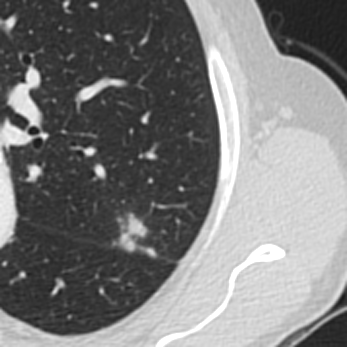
Chest CT, transverse slice, magnified, lung window.
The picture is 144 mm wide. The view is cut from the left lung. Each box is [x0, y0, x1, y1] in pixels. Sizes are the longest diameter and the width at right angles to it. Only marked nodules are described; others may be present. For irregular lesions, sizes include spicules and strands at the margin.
On this image: This slice shows at least two nodules. (1) 17 x 15 mm irregular nodule or cluster of touching nodules in the left lung, within [111, 213, 148, 250]. (2) Nodule, 6 x 4 mm, in the left lung, peripheral, within [145, 248, 157, 257].
Conclusion: Multiple pulmonary nodules, up to 17 mm here.